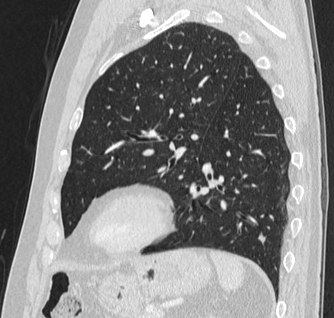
CT of the chest, sagittal reformatted image, lung window settings.
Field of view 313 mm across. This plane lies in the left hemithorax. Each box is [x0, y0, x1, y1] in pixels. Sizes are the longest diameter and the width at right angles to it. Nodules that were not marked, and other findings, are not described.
- Findings: A solid lung nodule is seen in the left basal lung, posterior; it measures about 8 by 6 mm on this plane.
- Position: It lies within [258, 236, 266, 241].